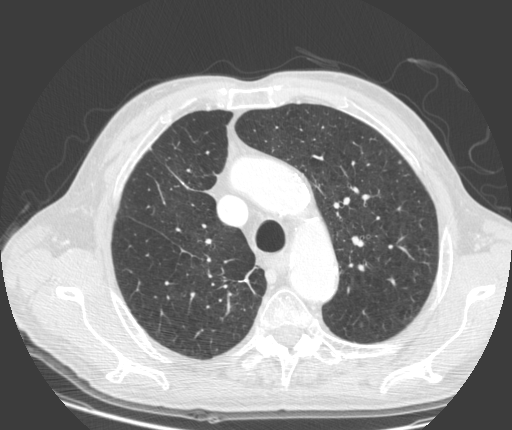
Thoracic CT with intravenous contrast, series of four axial images, cranial to caudal, lung window.
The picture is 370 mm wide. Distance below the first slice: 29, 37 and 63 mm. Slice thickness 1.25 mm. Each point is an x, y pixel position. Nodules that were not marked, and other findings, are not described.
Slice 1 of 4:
No nodule is marked on this slice.
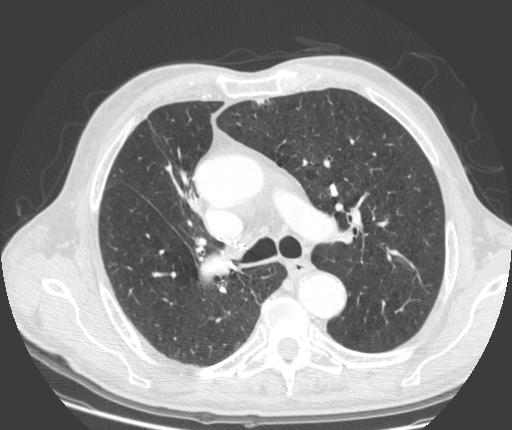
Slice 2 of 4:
Solid nodule in the lung, anteriorly, about 6 by 4 mm. It lies at (258, 102).
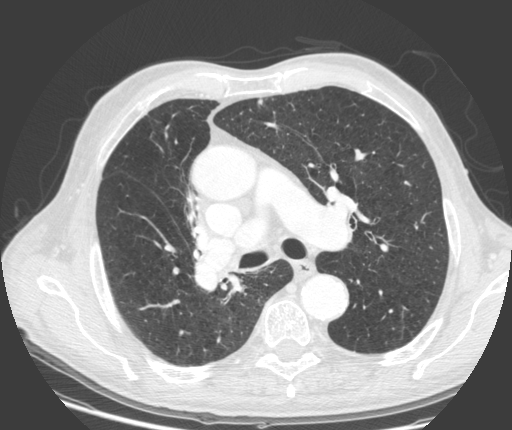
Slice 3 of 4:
At this level it is about 5 by 3 mm. It lies at (260, 101).
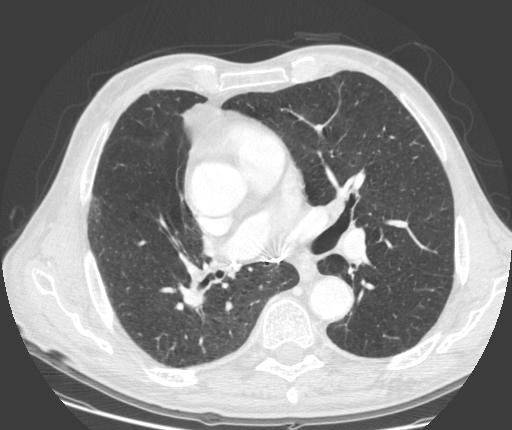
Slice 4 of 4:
No nodule is recorded at this level.
IMPRESSION: Nodule in the lung, up to 6 mm on these images.